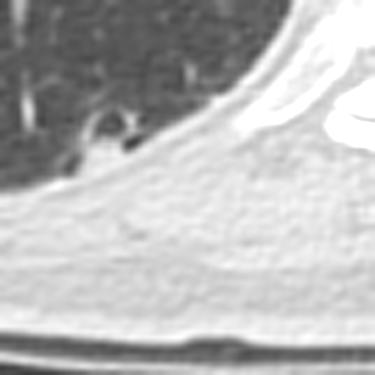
Thoracic CT, transverse slice, magnified, lung window settings.
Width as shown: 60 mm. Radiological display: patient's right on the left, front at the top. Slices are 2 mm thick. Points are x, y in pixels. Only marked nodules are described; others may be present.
Description: There is an ovoid solid nodule in the lung, measuring about 8 x 4 mm. It is dense throughout, with no ground-glass part. It lies at (103, 155).
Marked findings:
Solid nodule in the lung, 8 mm.